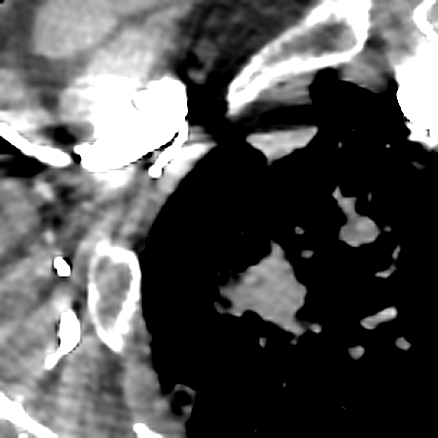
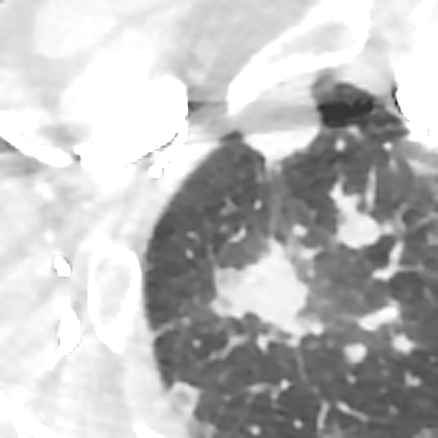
CT of the chest, magnified axial slice, shown in a soft-tissue window and a lung window.
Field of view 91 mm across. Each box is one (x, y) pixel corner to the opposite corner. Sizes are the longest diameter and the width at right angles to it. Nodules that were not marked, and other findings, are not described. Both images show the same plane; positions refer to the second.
FINDINGS: This slice shows three pulmonary nodules. (1) 0.7 x 0.6 cm nodule, against the costal pleura, within (170, 386) to (198, 421). (2) 2.0 x 1.7 cm solid nodule, within (212, 248) to (306, 329). (3) 2.0 x 1.5 cm solid nodule, against the costal pleura, within (242, 80) to (319, 162).
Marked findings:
Three pulmonary nodules, the largest 2.0 cm on this slice.